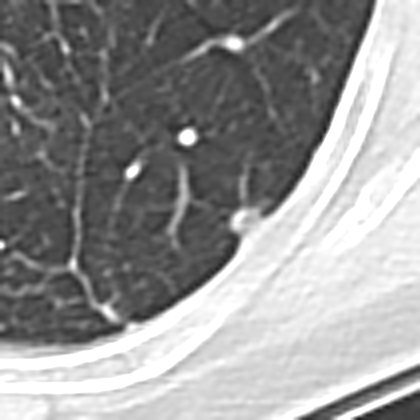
Thoracic CT, axial image, magnified, lung window (level -600, width 1500 HU).
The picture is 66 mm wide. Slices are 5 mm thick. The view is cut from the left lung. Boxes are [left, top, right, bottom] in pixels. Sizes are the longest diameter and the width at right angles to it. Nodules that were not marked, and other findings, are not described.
Solid nodule in the left lung, in contact with the chest wall pleura, about 6 x 4 mm. Location on the image: [228, 208, 261, 239].